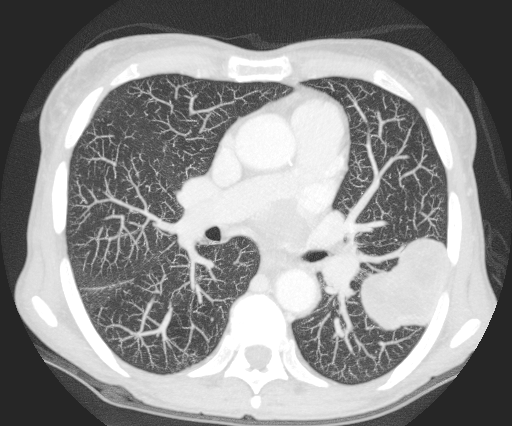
Thoracic CT, contrast-enhanced, axial maximum intensity projection, 9 mm slab, lung window.
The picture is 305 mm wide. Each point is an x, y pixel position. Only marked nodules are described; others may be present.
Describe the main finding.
This projection shows a solid lung mass of about 64 by 46 mm in the left mid zone.
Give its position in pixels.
Position: (409, 295).